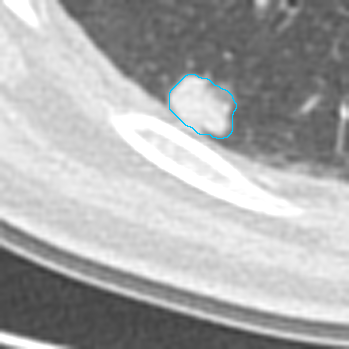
CT of the lungs, magnified axial image, lung window (level -600, width 1600 HU).
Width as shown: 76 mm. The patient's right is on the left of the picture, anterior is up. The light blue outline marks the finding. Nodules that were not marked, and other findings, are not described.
Description: This slice shows a solid nodule of about 16 by 12 mm in the lung.